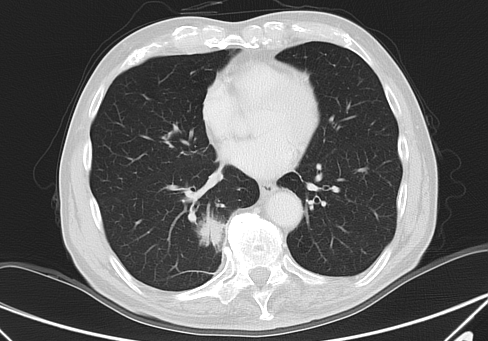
CT of the lungs, contrast-enhanced, series of seven axial images, cranial to caudal, lung window.
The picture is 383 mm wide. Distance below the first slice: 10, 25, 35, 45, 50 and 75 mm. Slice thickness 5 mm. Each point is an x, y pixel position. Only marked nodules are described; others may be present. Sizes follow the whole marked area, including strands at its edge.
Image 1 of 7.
Nodule in the right lower lung, posteriorly, about 29 x 24 mm. It lies at (211, 231).
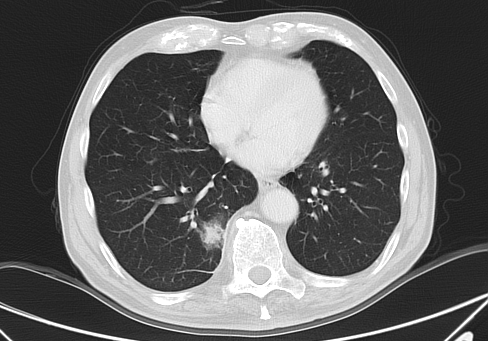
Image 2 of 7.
Nodule in the lower zone of the right lung, posterior, about 25 x 18 mm. Position: (213, 232).
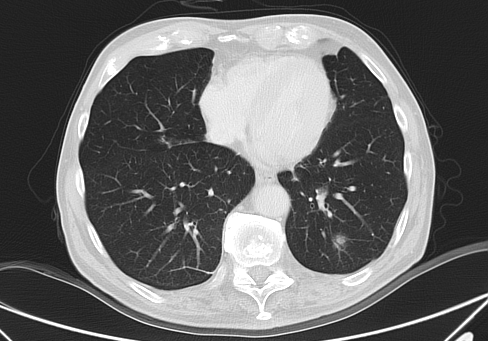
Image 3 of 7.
There is a nodule in the left lower lung, posteriorly, measuring about 11 x 9 mm. Location on the image: (341, 239).
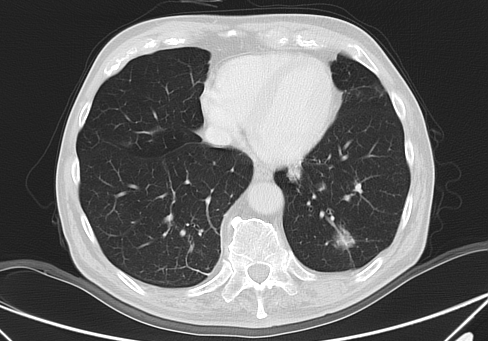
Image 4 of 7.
There are two pulmonary nodules on this slice. (1) Nodule, 14 x 12 mm, in the left lower zone, at (294, 175). (2) 20 x 15 mm nodule in the left lower zone, posteriorly, surrounded by aerated lung, at (343, 238).
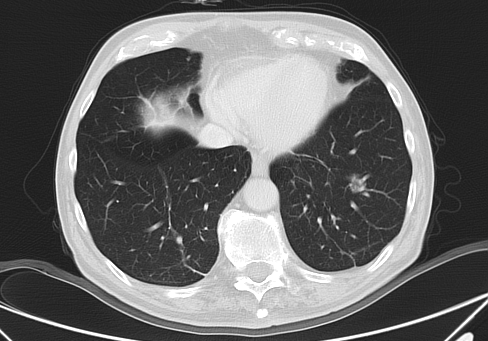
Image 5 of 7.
A round nodule is seen in the lower zone of the left lung, away from the chest wall; it measures about 15 x 14 mm on this slice. Location on the image: (357, 186).
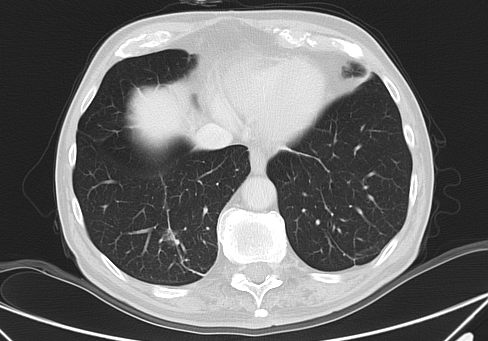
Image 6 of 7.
This slice shows a nodule of about 12 x 10 mm in the right basal zone, posteriorly. Position: (170, 235).
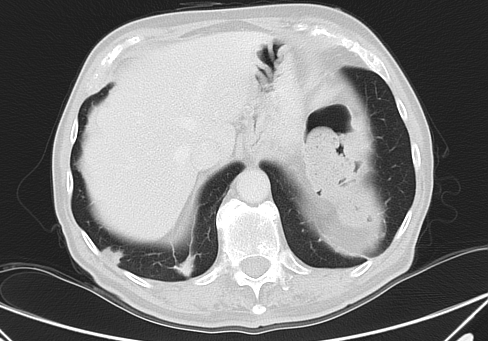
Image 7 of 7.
This slice shows at least two nodules. (1) Irregular nodule or cluster of touching nodules, 17 x 11 mm, in the basal zone of the right lung, posteriorly, abutting the pleura, at (114, 257). (2) 20 x 13 mm nodule in the basal zone of the right lung, posteriorly, at (187, 267).
IMPRESSION: These slices show multiple nodules in both lungs.